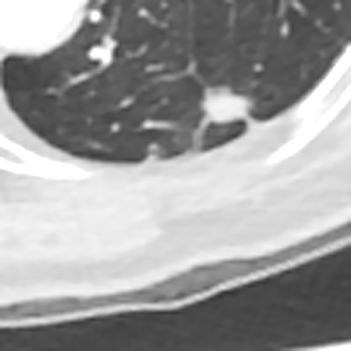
Chest CT, enlarged axial image, lung window.
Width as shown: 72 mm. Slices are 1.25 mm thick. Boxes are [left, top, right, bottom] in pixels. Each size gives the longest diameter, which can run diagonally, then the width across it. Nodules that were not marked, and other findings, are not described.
- Findings: There are two pulmonary nodules on this slice. (1) Nodule, 5 mm, in contact with the chest wall pleura, within [143, 140, 164, 161]. (2) 12 x 9 mm solid nodule, within [199, 88, 255, 130].